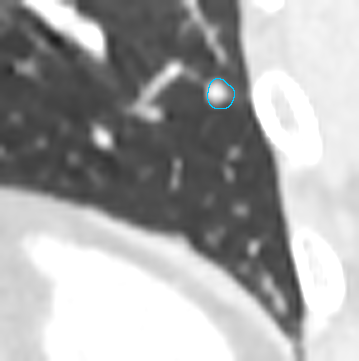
Chest CT, enlarged coronal reconstruction, lung window.
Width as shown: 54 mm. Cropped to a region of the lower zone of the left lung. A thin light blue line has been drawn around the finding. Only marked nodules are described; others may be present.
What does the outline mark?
Nodule in the left lower lung, about 0.4 x 0.4 cm.